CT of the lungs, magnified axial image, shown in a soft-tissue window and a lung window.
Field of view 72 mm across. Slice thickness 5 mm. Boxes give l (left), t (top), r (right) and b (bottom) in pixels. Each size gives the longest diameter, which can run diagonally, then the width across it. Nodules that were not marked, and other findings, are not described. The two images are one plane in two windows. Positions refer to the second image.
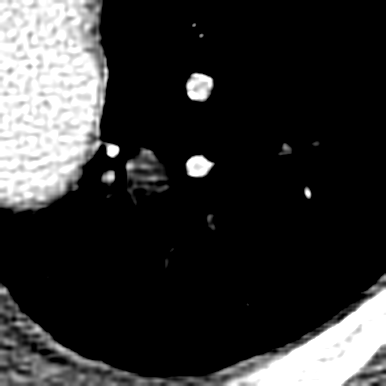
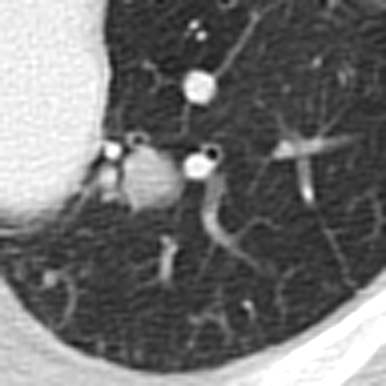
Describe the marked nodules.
Two nodules are seen on this slice. (1) 6 mm nodule, against the mediastinum or hilum, within l=92, t=161, r=116, b=188. (2) Solid nodule, 14 x 12 mm, within l=125, t=141, r=180, b=212.